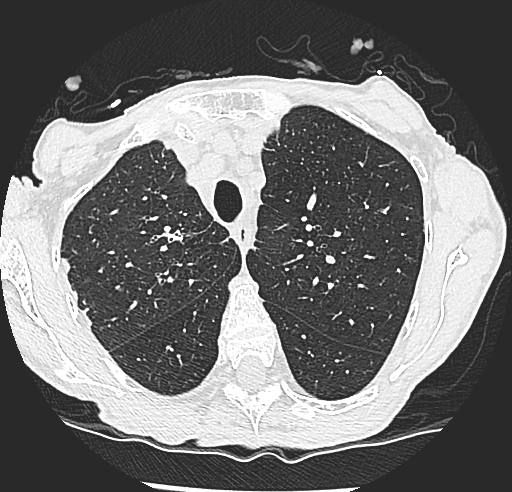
Thoracic CT, axial image, lung window (level -550, width 1400 HU).
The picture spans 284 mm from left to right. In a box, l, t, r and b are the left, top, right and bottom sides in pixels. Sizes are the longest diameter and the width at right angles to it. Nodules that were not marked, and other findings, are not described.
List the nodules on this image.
This slice shows at least three nodules. (1) 10 by 3 mm solid lesion in the right lung, in contact with the chest wall pleura, within l=62, t=258, r=69, b=276. (2) 10 by 4 mm solid lesion in the right lung, against the costal pleura, within l=71, t=289, r=78, b=305. (3) Irregular nodule or cluster of touching nodules, 12 by 5 mm, in the right lung, against the costal pleura, within l=79, t=308, r=91, b=325.